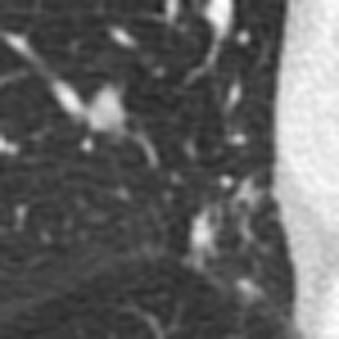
Chest CT, magnified axial slice, lung window (level -450, width 1500 HU).
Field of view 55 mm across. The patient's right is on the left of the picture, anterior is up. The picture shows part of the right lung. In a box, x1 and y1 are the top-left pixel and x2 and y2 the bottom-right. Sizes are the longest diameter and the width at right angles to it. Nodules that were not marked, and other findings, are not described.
FINDINGS: This slice shows two pulmonary nodules. (1) 8 x 6 mm solid lung nodule in the right lung, away from the chest wall, within x1=90 y1=86 x2=126 y2=130. (2) Solid lung nodule, 8 x 4 mm, in the right lung, away from the chest wall, within x1=190 y1=208 x2=216 y2=260.
Impression: Two pulmonary nodules, the largest 8 mm on this slice.